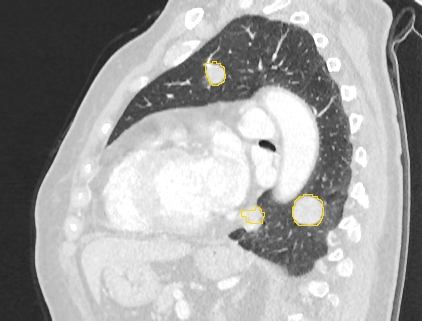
Thoracic CT with intravenous contrast, sagittal reconstruction, lung window.
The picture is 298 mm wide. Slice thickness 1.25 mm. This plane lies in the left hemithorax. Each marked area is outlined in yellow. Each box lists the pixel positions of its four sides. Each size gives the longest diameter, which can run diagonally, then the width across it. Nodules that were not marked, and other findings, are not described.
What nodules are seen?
There are three pulmonary nodules on this plane. (1) 17 by 14 mm solid nodule in the left upper lobe, within left=206, top=62, right=224, bottom=84. (2) 16 by 12 mm solid nodule in the left lower lobe, within left=242, top=208, right=263, bottom=222. (3) Solid nodule, 23 by 22 mm, in the left lower lobe, posteriorly, within left=293, top=195, right=322, bottom=224.